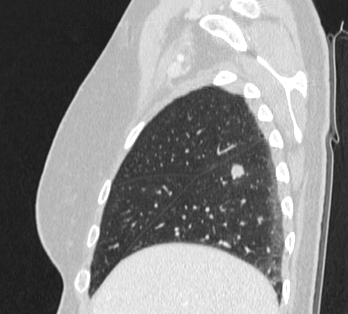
Thoracic CT, contrast-enhanced, sagittal reconstruction, lung window settings.
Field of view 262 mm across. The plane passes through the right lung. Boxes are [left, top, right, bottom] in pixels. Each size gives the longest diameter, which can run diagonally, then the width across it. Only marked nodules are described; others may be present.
On this image: Round solid nodule in the right mid lung, posteriorly, about 1.1 x 1.1 cm. Location on the image: [232, 165, 244, 176].
IMPRESSION: Right mid zone: solid nodule, 1.1 cm.